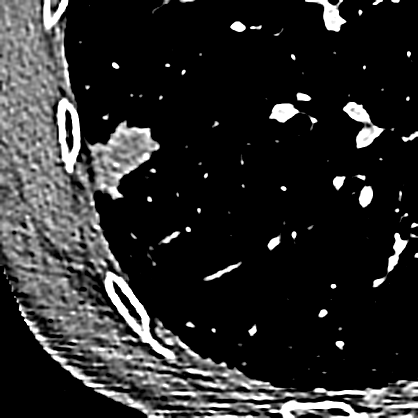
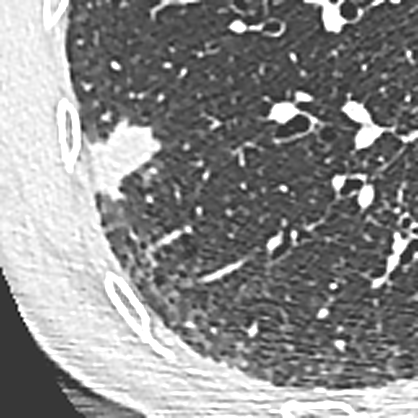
Chest CT, multiplanar views of a nodule.
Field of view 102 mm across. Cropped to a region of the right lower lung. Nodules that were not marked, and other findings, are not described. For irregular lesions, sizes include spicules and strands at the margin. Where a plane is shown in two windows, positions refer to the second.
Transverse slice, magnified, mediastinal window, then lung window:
Solid nodule in the lower zone of the right lung, abutting the pleura, about 21 by 17 mm. On the soft-tissue window it remains visible, about 90 HU.
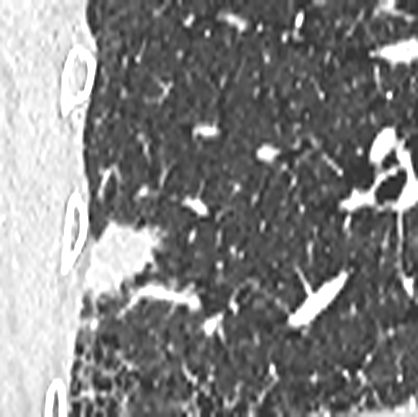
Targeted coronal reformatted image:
This plane shows a solid nodule of about 22 by 14 mm in the lower zone of the right lung.
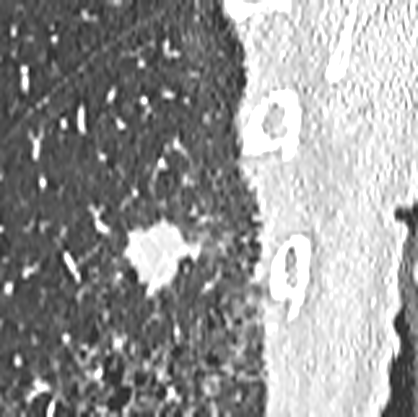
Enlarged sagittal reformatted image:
There is a solid nodule in the right lower lung, measuring about 19 by 16 mm.
Conclusion: Solid nodule in the right lower lung. It is 21 by 17 mm at its widest and spans 20 mm craniocaudally.